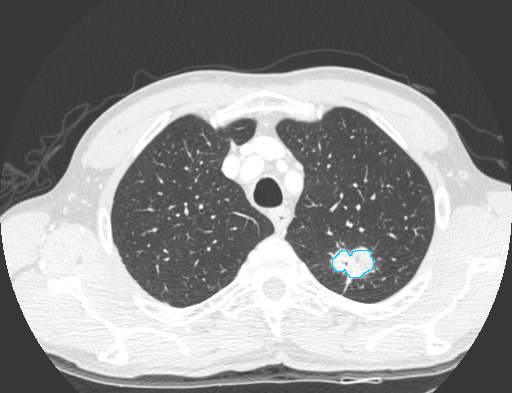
Chest CT, transverse slice, lung window.
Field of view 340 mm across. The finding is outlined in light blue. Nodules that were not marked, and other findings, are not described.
On this image: Solid nodule in the upper zone of the left lung, posteriorly, surrounded by aerated lung, about 27 by 18 mm. It is of uniform soft-tissue density and hides the vessels within it.
Impression: 27 mm solid nodule in the left upper zone.